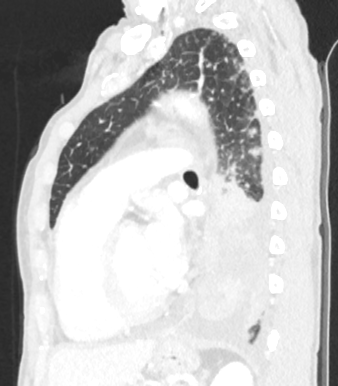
CT of the lungs, sagittal reconstruction, lung window settings.
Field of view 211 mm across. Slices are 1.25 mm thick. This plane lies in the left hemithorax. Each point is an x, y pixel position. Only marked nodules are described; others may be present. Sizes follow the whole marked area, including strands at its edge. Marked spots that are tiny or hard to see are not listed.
This plane shows at least two lesions. (1) 76 x 51 mm irregular mass or group of merging nodules in the left lung, posteriorly, at (238, 265). (2) Solid pulmonary nodule, 6 mm, in the upper zone of the left lung, posteriorly, at (253, 131).